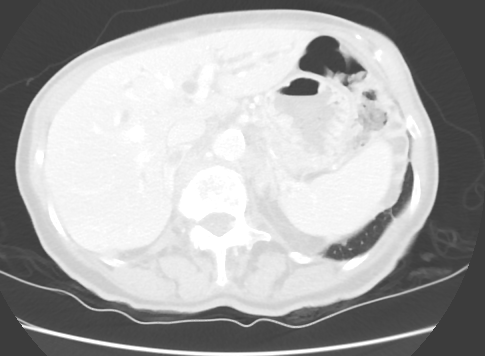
Chest CT, axial image, lung window (level -600, width 1600 HU).
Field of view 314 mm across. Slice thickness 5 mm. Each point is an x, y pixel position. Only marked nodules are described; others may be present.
On this image: There is a nodule in the left basal zone, posterior, measuring about 5 mm. Position: (344, 243).
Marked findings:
Nodule in the basal zone of the left lung, mean diameter 4 mm.